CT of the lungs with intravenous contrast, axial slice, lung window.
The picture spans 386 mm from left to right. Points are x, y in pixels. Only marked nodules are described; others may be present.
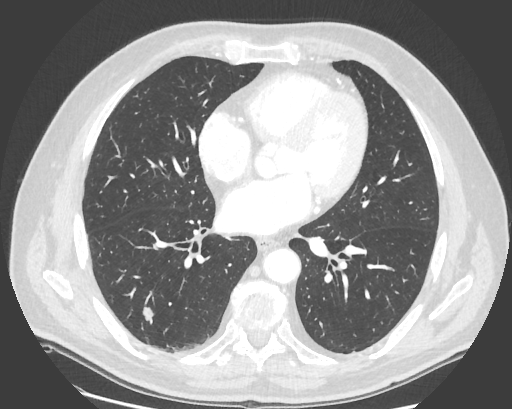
Findings: Solid pulmonary nodule in the right lung, posteriorly, about 12 x 9 mm. It is dense throughout, with no ground-glass part. It lies at (148, 313).